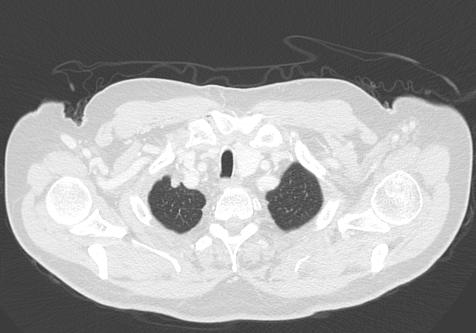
Chest CT, contrast-enhanced, series of five axial images, cranial to caudal, lung window (level -600, width 1600 HU).
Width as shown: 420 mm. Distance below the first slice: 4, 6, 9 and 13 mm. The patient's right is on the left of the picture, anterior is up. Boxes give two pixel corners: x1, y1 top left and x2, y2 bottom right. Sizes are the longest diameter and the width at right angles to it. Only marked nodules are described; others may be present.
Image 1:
There is a solid pulmonary nodule in the right upper lobe, measuring about 8 by 6 mm. Location on the image: x1=172 y1=178 x2=178 y2=187.
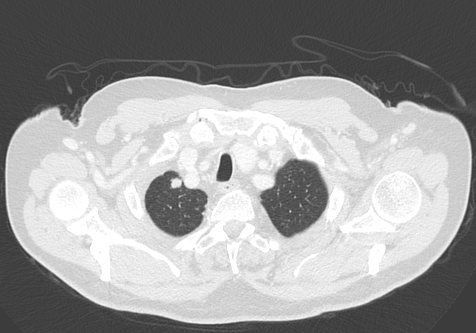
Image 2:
There is a round solid pulmonary nodule in the right upper lobe, abutting the mediastinal or hilar structures, measuring about 8 mm. It lies within x1=172 y1=180 x2=180 y2=188.
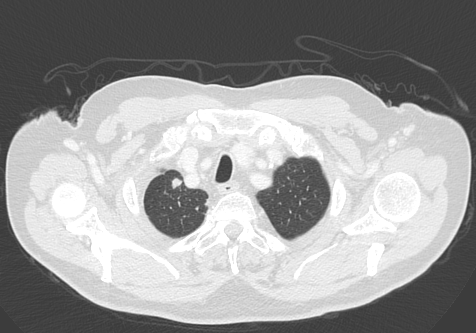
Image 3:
This slice shows a solid pulmonary nodule of about 8 by 6 mm in the right upper lobe. It lies within x1=174 y1=179 x2=181 y2=187.
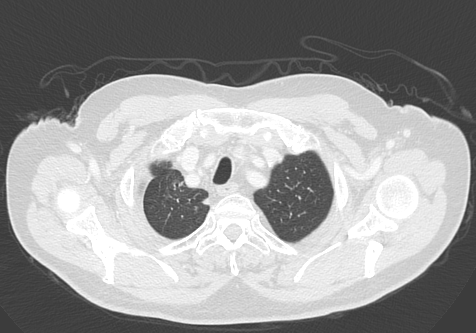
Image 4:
This slice shows a solid pulmonary nodule of about 6 mm in the right upper lobe. Position: x1=203 y1=199 x2=209 y2=204.
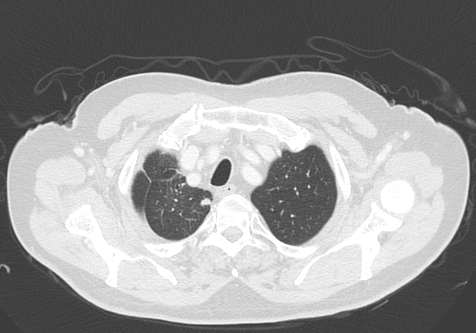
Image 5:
Solid pulmonary nodule in the right upper lobe, abutting the mediastinal or hilar structures, about 8 by 5 mm. It lies within x1=202 y1=199 x2=210 y2=205.
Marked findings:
Multiple pulmonary nodules in the right lung.